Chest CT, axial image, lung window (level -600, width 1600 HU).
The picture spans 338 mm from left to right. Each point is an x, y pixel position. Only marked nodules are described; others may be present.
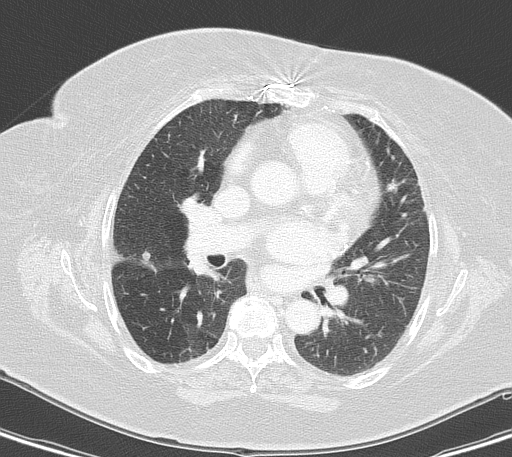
A solid nodule is seen in the right mid lung, surrounded by aerated lung; it measures about 0.6 x 0.5 cm on this slice. It is of uniform soft-tissue density and hides the vessels within it. Location on the image: (146, 255).